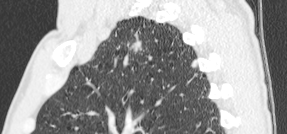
Thoracic CT, sagittal reformatted image, lung window.
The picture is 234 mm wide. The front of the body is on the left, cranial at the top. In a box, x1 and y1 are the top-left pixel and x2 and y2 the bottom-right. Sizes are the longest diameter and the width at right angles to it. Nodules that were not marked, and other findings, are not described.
This plane shows two pulmonary nodules. (1) 13 by 10 mm solid nodule, within x1=129 y1=39 x2=142 y2=53. (2) Solid nodule, 7 mm, posterior, within x1=192 y1=60 x2=198 y2=68.